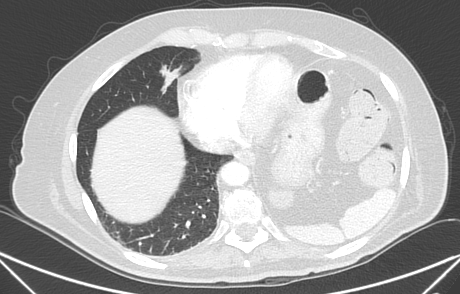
Thoracic CT, contrast-enhanced, whole-chest slice followed by magnified views.
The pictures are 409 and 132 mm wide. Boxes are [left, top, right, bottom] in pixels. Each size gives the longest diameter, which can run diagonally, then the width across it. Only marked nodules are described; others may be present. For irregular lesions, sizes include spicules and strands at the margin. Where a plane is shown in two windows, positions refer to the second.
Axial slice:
Irregular mass or group of merging nodules in the right lower lung, anterior, about 31 x 18 mm. It lies within [160, 65, 182, 94].
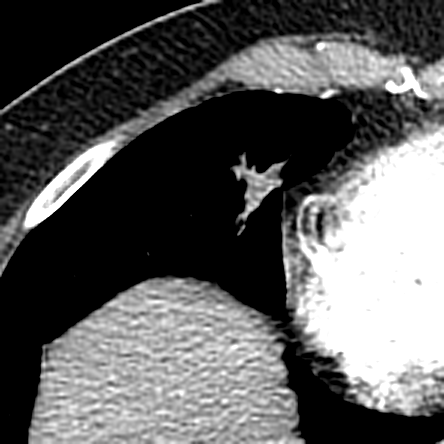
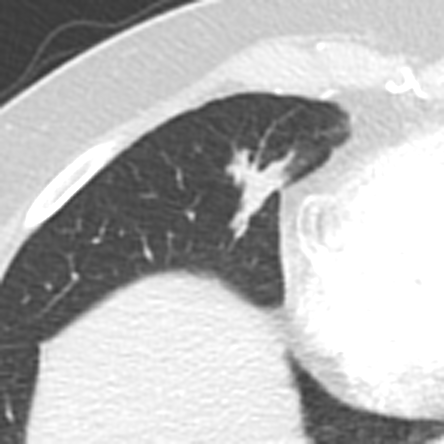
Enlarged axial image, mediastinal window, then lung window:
There is a group of merging nodules or irregular mass in the right lower lung, measuring about 31 x 18 mm. It is dense throughout, with no ground-glass part. It lies within [228, 150, 296, 239].
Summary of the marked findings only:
Solid mass in the right lower zone, up to 31 mm on these images.